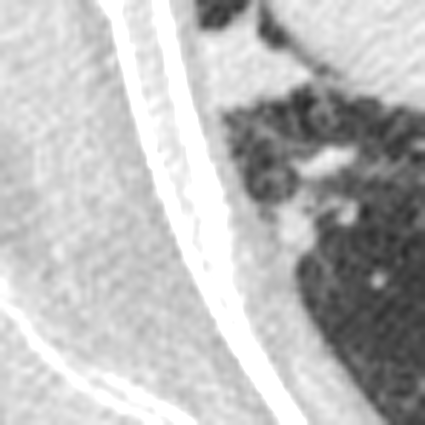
CT of the chest, targeted transverse slice, lung window.
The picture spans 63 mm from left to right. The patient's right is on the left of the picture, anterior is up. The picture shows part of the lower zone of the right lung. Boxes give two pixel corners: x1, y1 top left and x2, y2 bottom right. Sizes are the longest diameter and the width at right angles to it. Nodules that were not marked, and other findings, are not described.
There are two pulmonary nodules on this slice. (1) 15 by 14 mm solid nodule in the right lung, within x1=207 y1=25 x2=303 y2=114. (2) Nodule, 8 by 5 mm, in the right lower zone, within x1=281 y1=196 x2=315 y2=246.